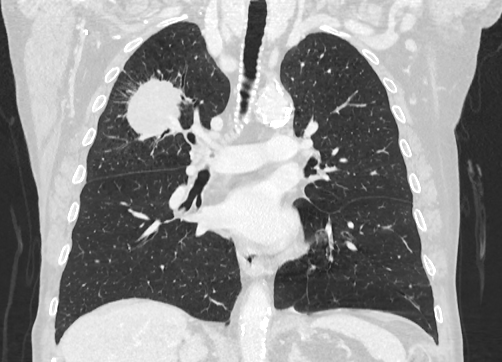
CT of the chest with intravenous contrast, coronal reformat, lung window settings.
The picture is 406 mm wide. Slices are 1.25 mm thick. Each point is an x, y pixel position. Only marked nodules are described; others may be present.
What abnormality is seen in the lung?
Solid mass in the right upper lobe, about 5.2 x 4.2 cm.
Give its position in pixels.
Location on the image: (153, 109).